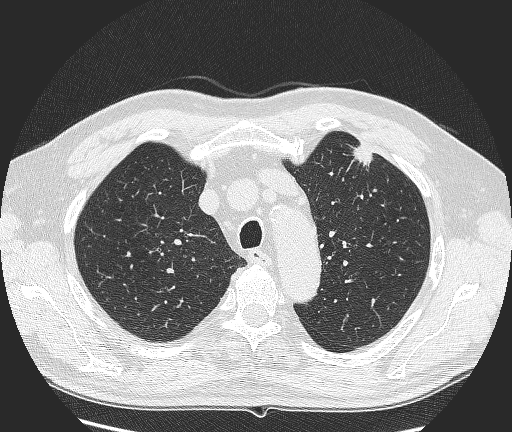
CT of the lungs, axial image, lung window settings.
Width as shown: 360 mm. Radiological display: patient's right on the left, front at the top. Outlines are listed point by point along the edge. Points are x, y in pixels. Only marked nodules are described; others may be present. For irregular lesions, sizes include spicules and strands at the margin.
A solid nodule is seen in the left upper zone, anterior; it measures about 23 x 14 mm on this slice. Its edge follows 347,144 353,149 354,151 353,157 359,164 361,163 362,167 366,166 367,168 369,168 370,163 373,160 373,150 369,149 365,145 353,148.